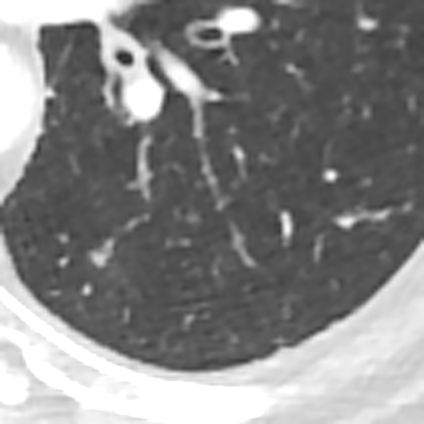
Thoracic CT, five magnified axial slices from top to bottom, lung window (level -600, width 1500 HU).
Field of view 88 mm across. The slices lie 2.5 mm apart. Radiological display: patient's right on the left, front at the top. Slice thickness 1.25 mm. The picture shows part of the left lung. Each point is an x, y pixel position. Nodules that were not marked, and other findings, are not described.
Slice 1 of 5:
This slice shows a solid pulmonary nodule of about 6 by 4 mm in the left lung. This slice passes near its upper edge. It lies at (101, 258).
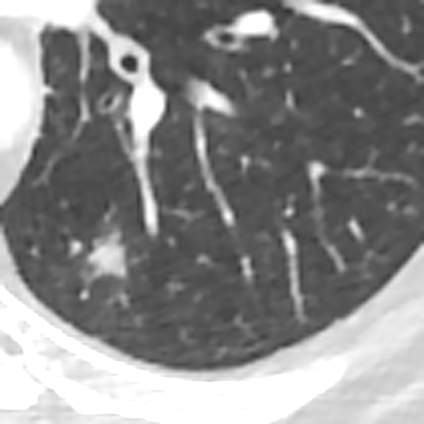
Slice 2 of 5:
There is a solid pulmonary nodule in the left lung, measuring about 12 by 9 mm. It is larger on the slices below.
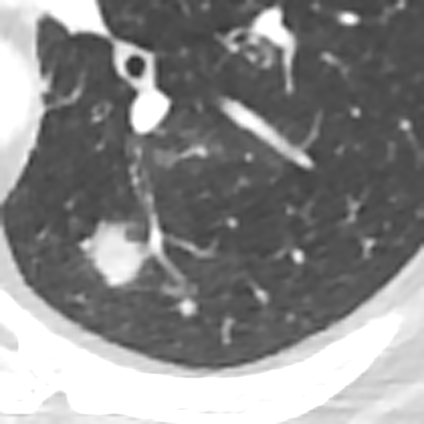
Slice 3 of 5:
There are two pulmonary nodules on this slice. (1) Solid pulmonary nodule, 14 by 13 mm, in the left lung, surrounded by aerated lung, at (116, 258). (2) 4 mm pulmonary nodule in the left lung, subpleural, at (188, 308).
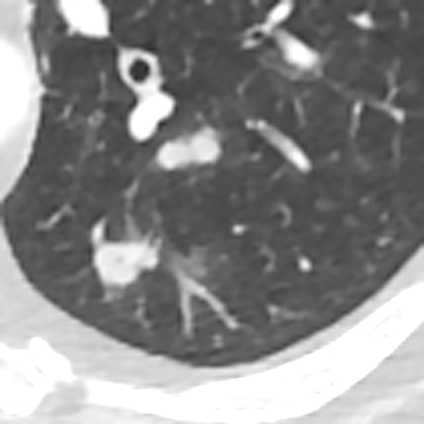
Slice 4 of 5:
This slice shows two pulmonary nodules. (1) Solid pulmonary nodule, 13 by 10 mm, in the left lung, at (118, 265). (2) 14 by 8 mm solid pulmonary nodule in the left lung, at (203, 147).
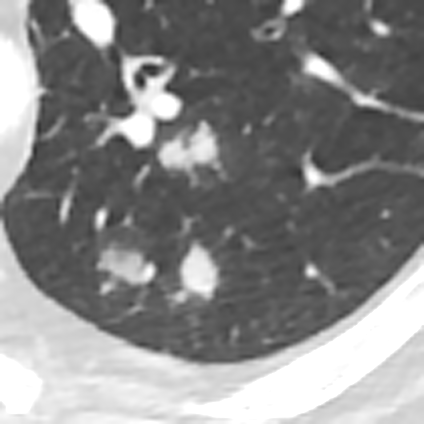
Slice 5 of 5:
There are three pulmonary nodules on this slice. (1) 11 by 10 mm solid pulmonary nodule in the left lung, at (122, 260). (2) Solid pulmonary nodule, 13 by 12 mm, in the left lung, surrounded by aerated lung, at (199, 151). (3) 12 by 7 mm solid pulmonary nodule in the left lung, subpleural, at (200, 265).
Summary: These slices show multiple nodules in the left lung.